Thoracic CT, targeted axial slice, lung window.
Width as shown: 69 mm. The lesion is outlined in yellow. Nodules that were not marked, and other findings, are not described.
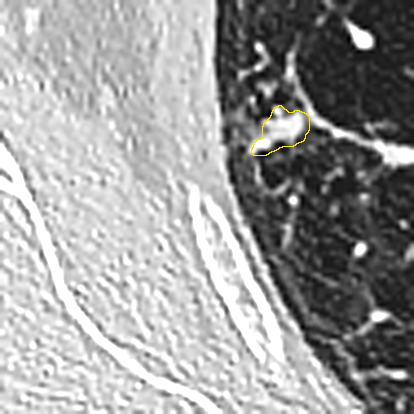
A solid nodule is seen in the lung, close to the pleura; it measures about 11 x 7 mm on this slice. It is of uniform soft-tissue density and hides the vessels within it.